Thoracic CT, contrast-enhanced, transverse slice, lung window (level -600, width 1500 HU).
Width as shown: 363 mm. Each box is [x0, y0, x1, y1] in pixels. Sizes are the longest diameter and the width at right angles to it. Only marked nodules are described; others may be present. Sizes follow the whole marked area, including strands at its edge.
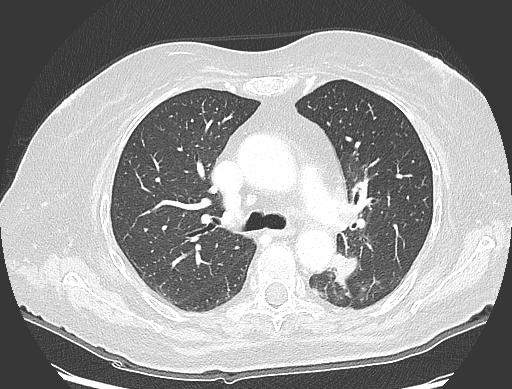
FINDINGS: Solid mass in the left mid zone, posteriorly, about 2.7 x 2.0 cm. Position: [330, 254, 357, 290].